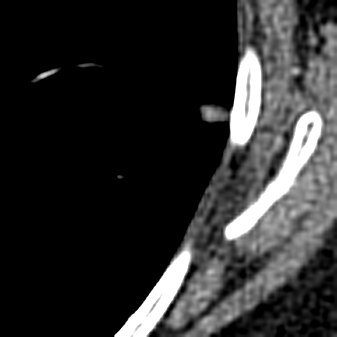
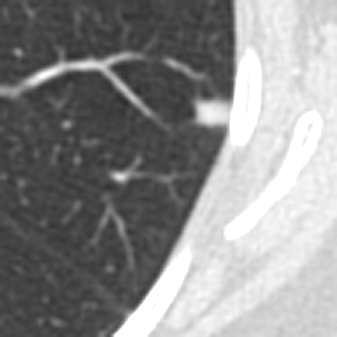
Chest CT, enlarged axial slice, mediastinal window, then lung window.
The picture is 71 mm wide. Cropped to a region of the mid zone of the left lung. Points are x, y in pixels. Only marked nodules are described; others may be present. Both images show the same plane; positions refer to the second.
On this image: Solid nodule in the left mid lung, in contact with the chest wall pleura, about 8 mm. Location on the image: (217, 115).
Conclusion: 8 mm solid nodule in the mid zone of the left lung.